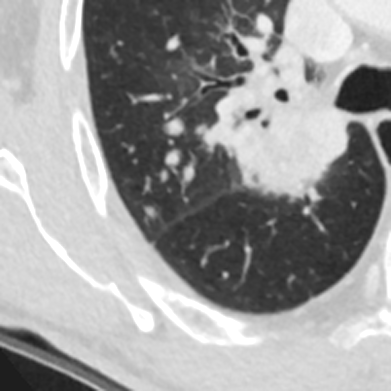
Chest CT, targeted transverse slice, lung window.
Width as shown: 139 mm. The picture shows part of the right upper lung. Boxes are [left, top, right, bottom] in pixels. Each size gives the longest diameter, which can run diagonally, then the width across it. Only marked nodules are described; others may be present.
On this image: Three lesions are seen on this slice. (1) 7 by 5 mm solid nodule in the right lung, surrounded by aerated lung, within [166, 149, 182, 166]. (2) 5 mm nodule in the right lung, surrounded by aerated lung, within [182, 169, 192, 182]. (3) Solid lung mass, 50 by 48 mm, in the right upper zone, within [206, 60, 345, 195].
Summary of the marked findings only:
Three pulmonary lesions, the largest 50 mm on this slice.